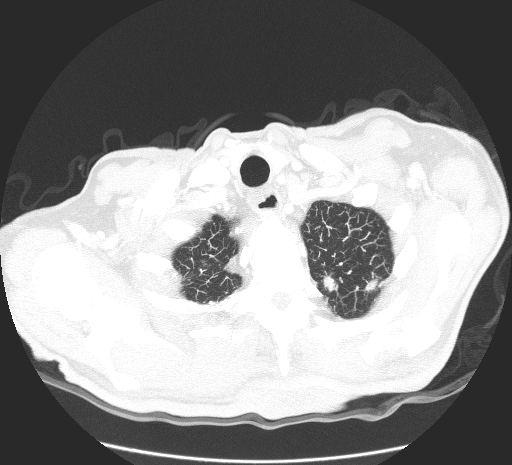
CT of the lungs, contrast-enhanced, axial maximum intensity projection, 10 mm slab, lung window (level -550, width 1400 HU).
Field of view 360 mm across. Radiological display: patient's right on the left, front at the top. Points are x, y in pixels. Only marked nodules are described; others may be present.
On this image: Two nodules are seen on this projection. (1) Solid lung nodule, 1.4 x 1.0 cm, in the left lung, posteriorly, at (330, 284). (2) Solid lung nodule, 1.5 x 0.7 cm, in the left lung, posteriorly, at (371, 286).
Conclusion: Multiple pulmonary nodules in the left lung, up to 1.5 cm here.